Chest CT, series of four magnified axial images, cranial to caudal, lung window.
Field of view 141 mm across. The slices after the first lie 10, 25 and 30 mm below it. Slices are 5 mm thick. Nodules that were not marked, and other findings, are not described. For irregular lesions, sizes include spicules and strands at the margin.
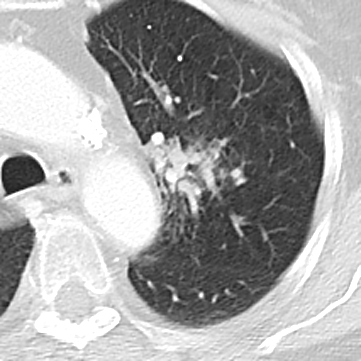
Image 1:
Solid mass in the lung, about 25 by 21 mm.
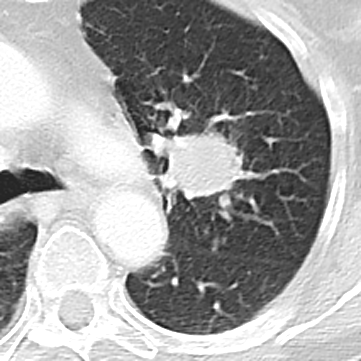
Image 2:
A solid mass is seen in the lung; it measures about 31 by 26 mm on this slice.
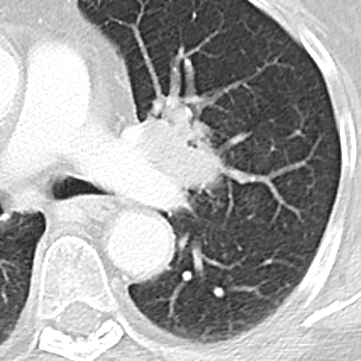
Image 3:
Solid mass in the lung, about 32 by 19 mm.
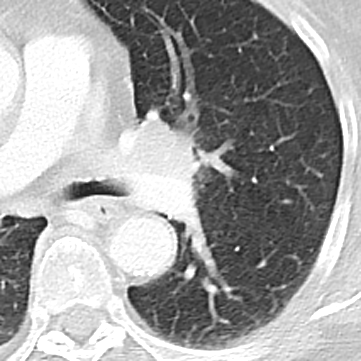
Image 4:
A solid mass is seen in the lung; it measures about 27 by 22 mm on this slice.
Summary: Solid mass in the lung, up to 32 mm on these images.